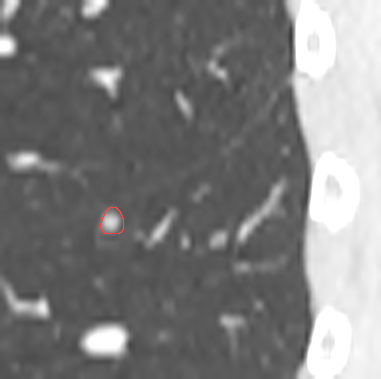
CT of the chest, magnified sagittal reformat, lung window (level -600, width 1500 HU).
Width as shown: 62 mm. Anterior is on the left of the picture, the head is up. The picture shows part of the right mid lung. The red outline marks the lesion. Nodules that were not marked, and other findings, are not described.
Lung nodule in the mid zone of the right lung, about 4 mm.